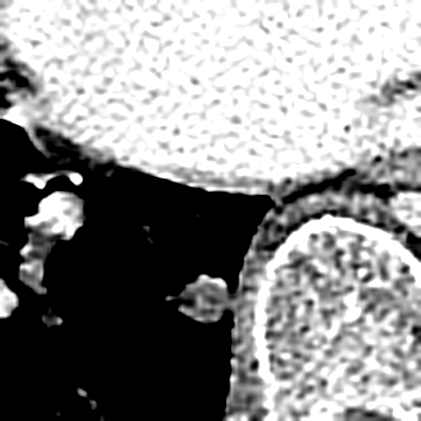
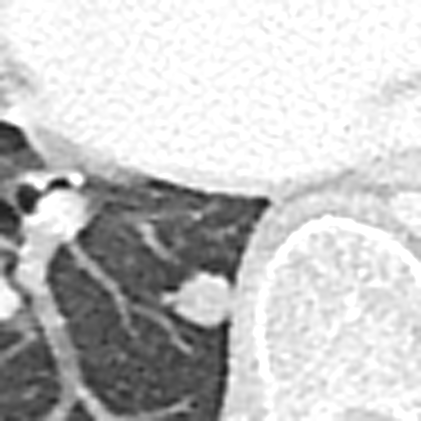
CT of the lungs, enlarged axial image, mediastinal window, then lung window.
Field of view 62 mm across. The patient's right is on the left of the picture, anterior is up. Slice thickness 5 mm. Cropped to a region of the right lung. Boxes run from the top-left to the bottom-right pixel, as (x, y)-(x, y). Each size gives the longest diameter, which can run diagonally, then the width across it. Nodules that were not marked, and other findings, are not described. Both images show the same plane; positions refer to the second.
A solid pulmonary nodule is seen in the right lung; it measures about 0.9 x 0.8 cm on this slice. Its bounding box is (175, 273)-(232, 326).